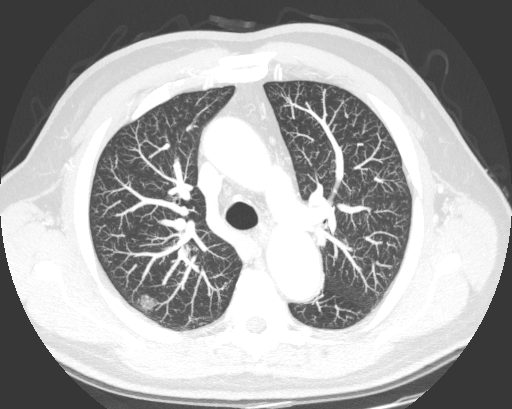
CT of the chest with intravenous contrast, axial maximum intensity projection, 11 mm slab, lung window (level -600, width 1500 HU).
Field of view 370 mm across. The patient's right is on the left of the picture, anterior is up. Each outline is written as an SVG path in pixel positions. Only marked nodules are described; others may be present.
{"findings": "Nodule in the right lung, posterior, about 14 x 11 mm.", "position": "Its edge follows M142 295L141 302L139 303L141 304V308L145 312L153 310V308L156 306L154 300L148 295Z.", "impression": "Right lung: nodule, 14 mm."}